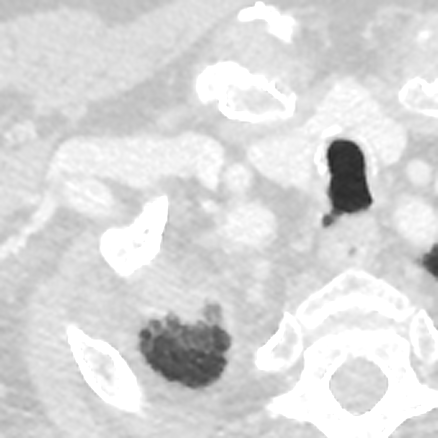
CT of the chest, series of seven enlarged axial images, cranial to caudal, lung window settings.
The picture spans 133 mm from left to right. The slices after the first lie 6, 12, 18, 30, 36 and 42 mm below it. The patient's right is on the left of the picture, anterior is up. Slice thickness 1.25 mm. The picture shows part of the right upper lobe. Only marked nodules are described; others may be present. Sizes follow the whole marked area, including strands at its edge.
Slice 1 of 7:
A solid mass is seen in the right upper lobe; it measures about 34 x 21 mm on this slice. It is larger on the slices below.
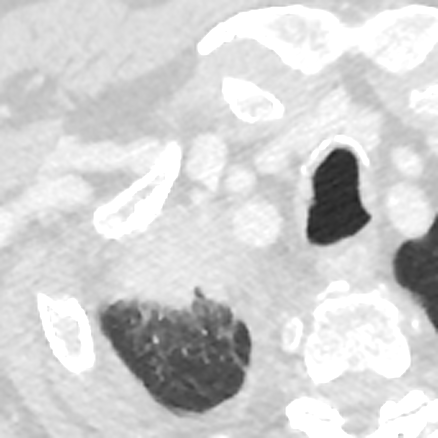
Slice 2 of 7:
About 37 x 22 mm here. It is larger on the slices below.
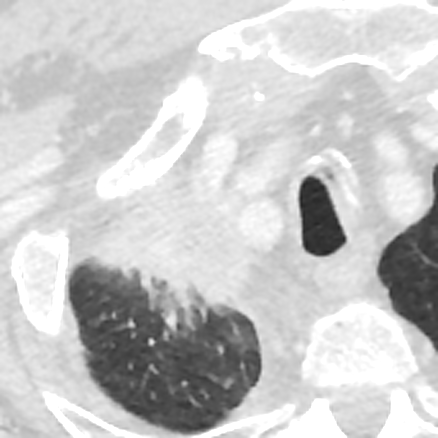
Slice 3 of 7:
About 50 x 31 mm here.
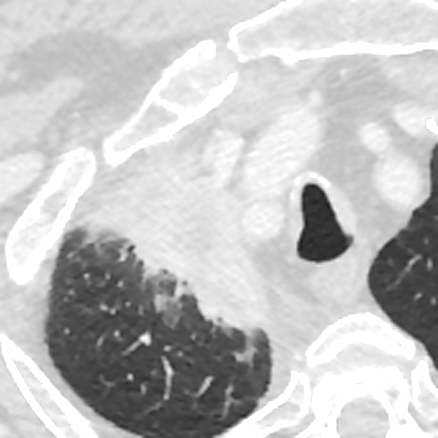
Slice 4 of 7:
It measures about 68 x 38 mm on this slice. It is dense throughout, with no ground-glass part.
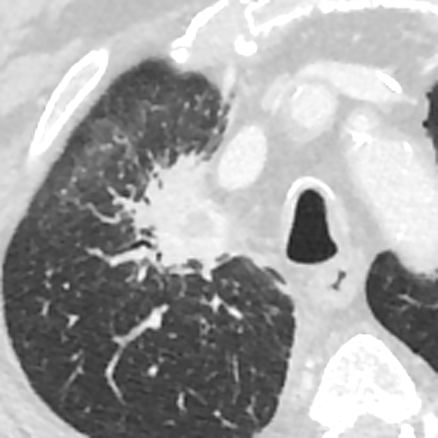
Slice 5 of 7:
At this level it is about 50 x 37 mm.
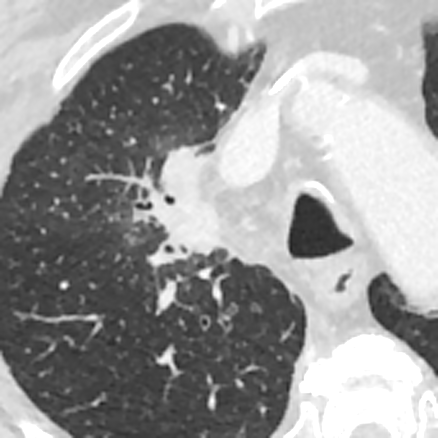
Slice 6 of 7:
About 35 x 21 mm here. It is larger on the slices above.
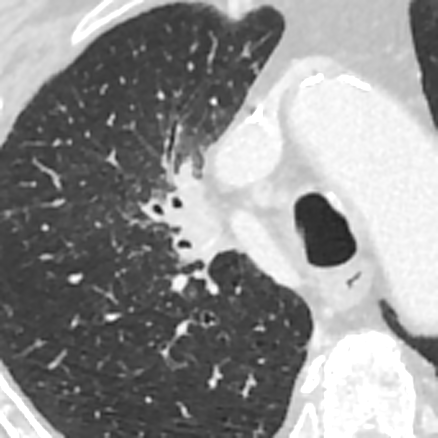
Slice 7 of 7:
The mass measures about 32 x 18 mm here. It is larger on the slices above.
Conclusion: Solid mass in the right upper lobe, up to 68 mm on these images.